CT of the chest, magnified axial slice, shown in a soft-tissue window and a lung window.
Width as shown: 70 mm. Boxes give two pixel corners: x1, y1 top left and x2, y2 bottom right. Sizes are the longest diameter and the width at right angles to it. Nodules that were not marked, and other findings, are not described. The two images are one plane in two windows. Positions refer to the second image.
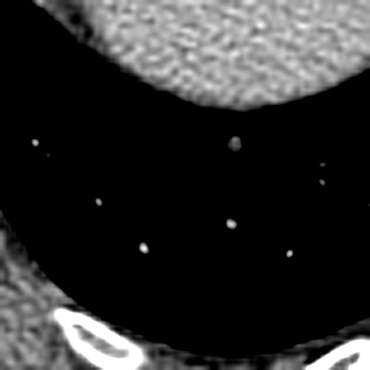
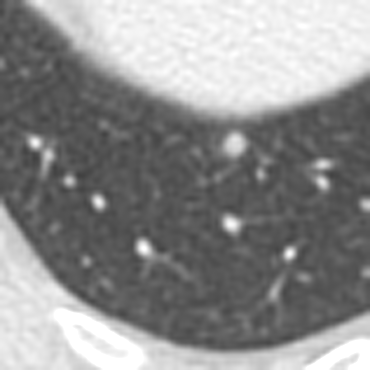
There is a nodule in the lung, measuring about 5 mm. Location on the image: x1=225 y1=131 x2=247 y2=158.